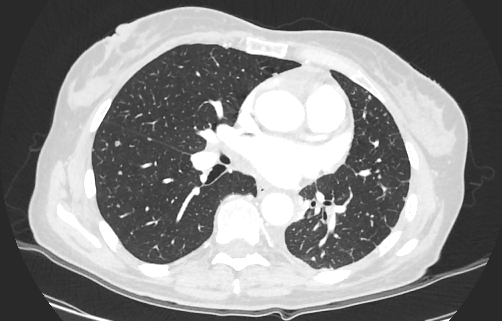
Chest CT, contrast-enhanced, series of six axial images, cranial to caudal, lung window.
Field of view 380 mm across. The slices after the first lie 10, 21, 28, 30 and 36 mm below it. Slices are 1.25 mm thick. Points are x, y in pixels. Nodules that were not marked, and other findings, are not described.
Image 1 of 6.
Eight nodules are seen on this slice. (1) Pulmonary nodule, 0.5 x 0.4 cm, in the right mid zone, surrounded by aerated lung, at (117, 144). (2) 0.4 x 0.3 cm pulmonary nodule in the mid zone of the right lung, posteriorly, at (118, 206). (3) Pulmonary nodule, 0.4 x 0.4 cm, in the mid zone of the right lung, away from the chest wall, at (120, 172). (4) 0.4 x 0.3 cm pulmonary nodule in the right mid lung, posteriorly, surrounded by aerated lung, at (147, 208). (5) 0.3 x 0.2 cm pulmonary nodule in the right mid lung, posterior, at (210, 211). (6) Pulmonary nodule, 0.3 x 0.3 cm, in the left lung, posteriorly, surrounded by aerated lung, at (367, 214). (7) 0.4 x 0.3 cm pulmonary nodule in the left lung, anterior, at (370, 97). (8) 0.3 x 0.3 cm pulmonary nodule in the left lung, anterior, at (385, 115).
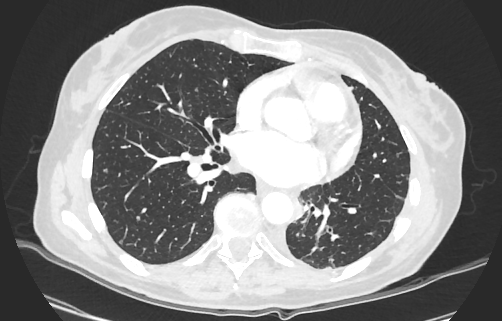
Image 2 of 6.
Four nodules are seen on this slice. (1) Pulmonary nodule, 0.4 x 0.3 cm, in the right lung, at (105, 170). (2) 0.5 x 0.4 cm pulmonary nodule in the right lung, posteriorly, surrounded by aerated lung, at (138, 217). (3) Pulmonary nodule, 0.3 x 0.3 cm, in the right lung, anteriorly, away from the chest wall, at (196, 66). (4) 0.3 x 0.2 cm pulmonary nodule in the right lung, anterior, surrounded by aerated lung, at (196, 90).
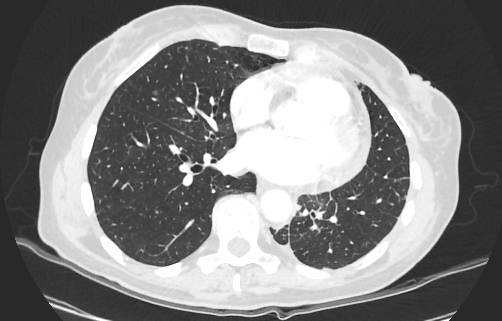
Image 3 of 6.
There are three pulmonary nodules on this slice. (1) 0.5 x 0.3 cm lesion in the right lung, anterior, at (154, 93). (2) 0.3 x 0.2 cm pulmonary nodule in the right lung, posteriorly, at (157, 212). (3) Pulmonary nodule, 0.3 x 0.3 cm, in the right lower lung, posterior, surrounded by aerated lung, at (186, 204).
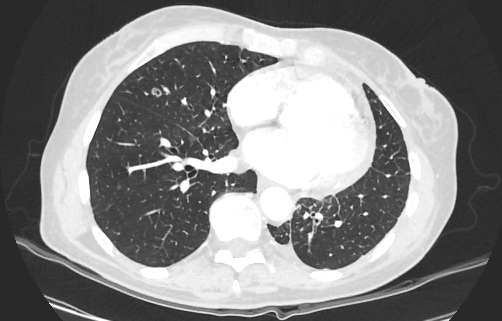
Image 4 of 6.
This slice shows a lesion of about 0.7 x 0.7 cm in the right lung, anteriorly. Location on the image: (157, 92).
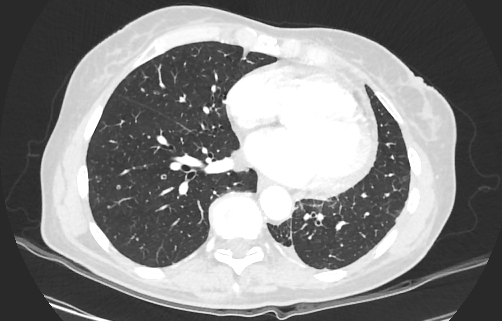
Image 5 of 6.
Three nodules are seen on this slice. (1) Pulmonary nodule, 0.3 x 0.2 cm, in the right lower zone, posterior, at (108, 207). (2) 0.4 x 0.4 cm pulmonary nodule in the right lower lung, surrounded by aerated lung, at (118, 187). (3) 0.5 x 0.4 cm pulmonary nodule in the lower zone of the right lung, surrounded by aerated lung, at (164, 176).
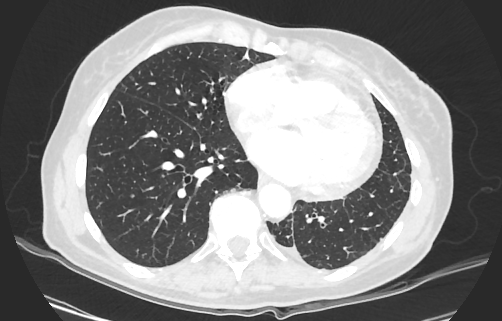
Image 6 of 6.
This slice shows a pulmonary nodule of about 0.3 x 0.3 cm in the right lower zone, surrounded by aerated lung. Position: (132, 196).
IMPRESSION: These slices show multiple nodules in both lungs.